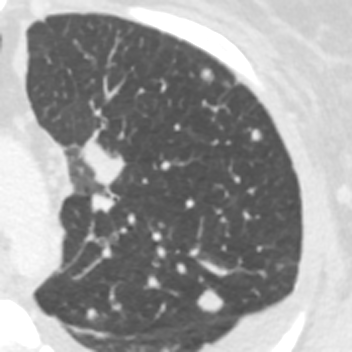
CT of the chest, seven enlarged axial slices from top to bottom, lung window settings.
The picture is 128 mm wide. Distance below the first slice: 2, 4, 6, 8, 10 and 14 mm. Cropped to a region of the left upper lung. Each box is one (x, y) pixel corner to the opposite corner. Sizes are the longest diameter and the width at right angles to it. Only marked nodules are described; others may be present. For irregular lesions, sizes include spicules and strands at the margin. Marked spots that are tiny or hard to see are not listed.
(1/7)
At least seven nodules are seen on this slice. (1) 0.5 x 0.4 cm pulmonary nodule in the left lung, within (85, 308) to (95, 321). (2) Irregular nodule or cluster of touching nodules, 2.4 x 1.4 cm, in the left upper lung, within (79, 132) to (126, 191). (3) 0.4 x 0.4 cm pulmonary nodule in the left lung, within (112, 300) to (122, 311). (4) Pulmonary nodule, 0.6 x 0.5 cm, in the left lung, surrounded by aerated lung, within (147, 276) to (160, 290). (5) 0.6 x 0.5 cm pulmonary nodule in the left lung, within (200, 71) to (213, 84). (6) 1.1 x 1.0 cm pulmonary nodule in the left lung, close to the pleura, within (195, 289) to (224, 313). (7) 0.5 x 0.5 cm pulmonary nodule in the left lung, within (250, 130) to (262, 141).
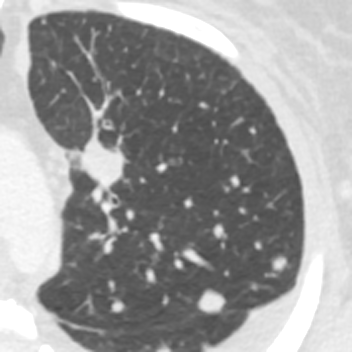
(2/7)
At least six nodules are seen on this slice. (1) 2.1 x 1.6 cm solid pulmonary nodule in the upper zone of the left lung, within (81, 138) to (120, 193). (2) 0.7 x 0.5 cm pulmonary nodule in the left lung, away from the chest wall, within (111, 298) to (124, 316). (3) Pulmonary nodule, 1.2 x 1.1 cm, in the left lung, close to the pleura, within (198, 289) to (228, 314). (4) 0.7 x 0.4 cm pulmonary nodule in the left lung, away from the chest wall, within (212, 221) to (224, 242). (5) Pulmonary nodule, 0.4 x 0.3 cm, in the left lung, within (233, 178) to (240, 188). (6) Pulmonary nodule, 0.7 x 0.7 cm, in the left lung, close to the pleura, within (269, 255) to (288, 273).
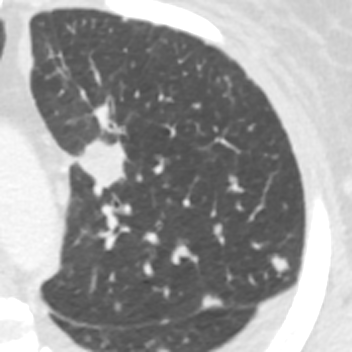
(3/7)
At least six nodules are seen on this slice. (1) 0.9 x 0.6 cm solid pulmonary nodule in the left upper lung, within (95, 105) to (108, 130). (2) 2.0 x 1.8 cm solid pulmonary nodule in the left upper zone, within (77, 140) to (124, 193). (3) 0.9 x 0.8 cm pulmonary nodule in the left lung, surrounded by aerated lung, within (174, 245) to (195, 265). (4) Pulmonary nodule, 0.9 x 0.6 cm, in the left lung, within (200, 293) to (223, 310). (5) 0.5 x 0.4 cm pulmonary nodule in the left lung, within (214, 225) to (226, 236). (6) 0.8 x 0.6 cm pulmonary nodule in the left lung, close to the pleura, within (271, 255) to (290, 272).
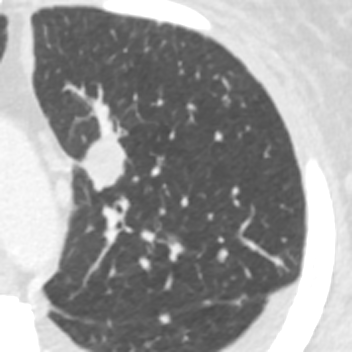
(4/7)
There are four pulmonary nodules on this slice. (1) Solid pulmonary nodule, 2.1 x 1.6 cm, in the left upper lung, within (85, 136) to (128, 193). (2) 0.5 x 0.4 cm pulmonary nodule in the left lung, within (158, 314) to (169, 323). (3) 0.7 x 0.5 cm pulmonary nodule in the left lung, within (170, 243) to (183, 260). (4) 0.5 x 0.4 cm pulmonary nodule in the left lung, within (218, 251) to (228, 264).
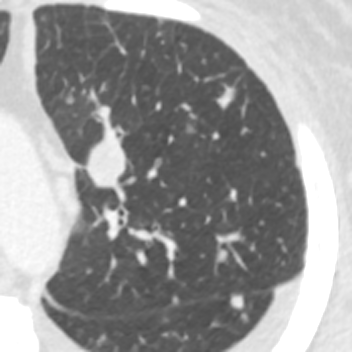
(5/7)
At least four nodules are seen on this slice. (1) 2.9 x 1.5 cm cluster of touching nodules or irregular nodule in the left upper zone, within (87, 107) to (126, 187). (2) 0.6 x 0.4 cm pulmonary nodule in the left lung, within (216, 251) to (228, 265). (3) 1.0 x 0.6 cm pulmonary nodule in the left lung, peripheral, within (218, 85) to (238, 110). (4) 0.7 x 0.5 cm pulmonary nodule in the left lung, within (233, 295) to (248, 312).
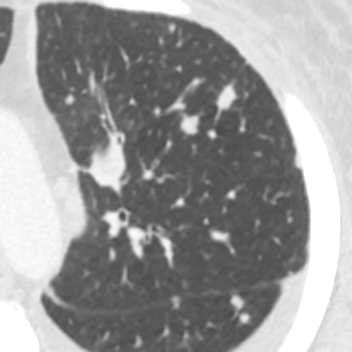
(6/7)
This slice shows eight pulmonary nodules. (1) 0.4 x 0.4 cm pulmonary nodule in the left lung, within (65, 95) to (74, 106). (2) 2.2 x 1.4 cm solid pulmonary nodule in the left upper zone, within (89, 134) to (126, 193). (3) 0.4 x 0.3 cm pulmonary nodule in the left lung, peripheral, within (168, 24) to (175, 33). (4) 0.5 x 0.4 cm pulmonary nodule in the left lung, within (172, 299) to (181, 311). (5) 0.9 x 0.7 cm pulmonary nodule in the left lung, within (180, 113) to (201, 135). (6) 1.1 x 0.6 cm pulmonary nodule in the left lung, subpleural, within (218, 84) to (238, 112). (7) Pulmonary nodule, 0.6 x 0.5 cm, in the left lung, peripheral, within (233, 297) to (245, 312). (8) 0.4 x 0.4 cm pulmonary nodule in the left lung, subpleural, within (241, 314) to (248, 323).
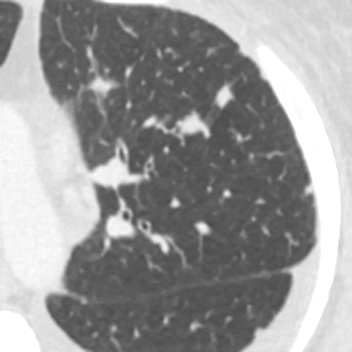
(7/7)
This slice shows four pulmonary nodules. (1) 1.1 x 0.7 cm pulmonary nodule in the left lung, within (88, 77) to (118, 94). (2) Solid pulmonary nodule, 1.4 x 1.1 cm, in the left upper lung, within (91, 158) to (128, 187). (3) Pulmonary nodule, 1.2 x 0.9 cm, in the left lung, away from the chest wall, within (179, 113) to (209, 136). (4) Pulmonary nodule, 1.0 x 0.7 cm, in the left lung, close to the pleura, within (215, 83) to (234, 109).
Impression: These slices show multiple nodules in the left lung.